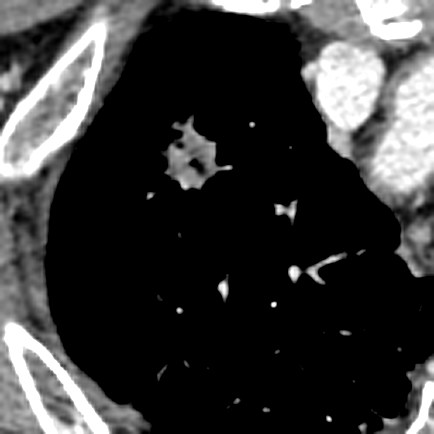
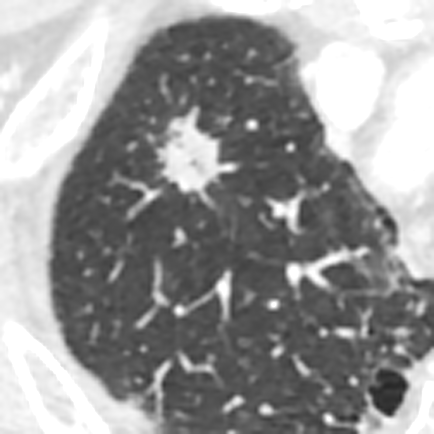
CT of the lungs, magnified axial image, shown in a soft-tissue window and a lung window.
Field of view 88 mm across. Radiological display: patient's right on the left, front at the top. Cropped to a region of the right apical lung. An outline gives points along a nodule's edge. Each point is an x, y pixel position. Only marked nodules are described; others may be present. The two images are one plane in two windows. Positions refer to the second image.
On this image: An irregularly shaped solid nodule is seen in the right apical zone; it measures about 15 x 13 mm on this slice. It is of soft-tissue attenuation, about 40 HU. Its outline runs through 176,122 182,146 172,143 163,152 169,161 166,174 184,188 201,188 211,175 231,167 214,161 216,143 198,134 191,119.
Conclusion: 15 mm solid nodule in the right apical lung.